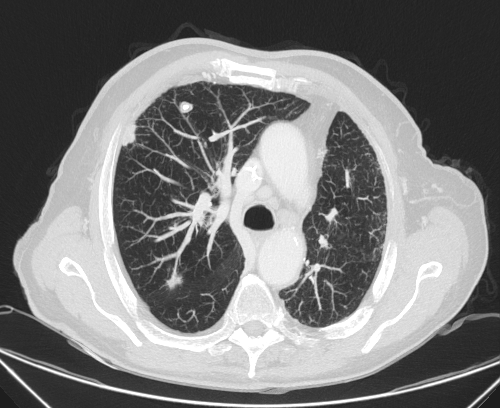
CT of the chest, contrast-enhanced, axial maximum intensity projection, 10 mm slab, lung window.
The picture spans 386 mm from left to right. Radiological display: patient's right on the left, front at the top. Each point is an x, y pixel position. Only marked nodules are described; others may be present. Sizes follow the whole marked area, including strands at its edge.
There are three pulmonary nodules on this projection. (1) Solid nodule, 23 by 13 mm, in the right upper lobe, anteriorly, at (129, 135). (2) Solid nodule, 22 by 12 mm, in the upper zone of the right lung, posteriorly, at (175, 279). (3) Nodule, 12 by 11 mm, in the right upper lobe, anterior, at (185, 107).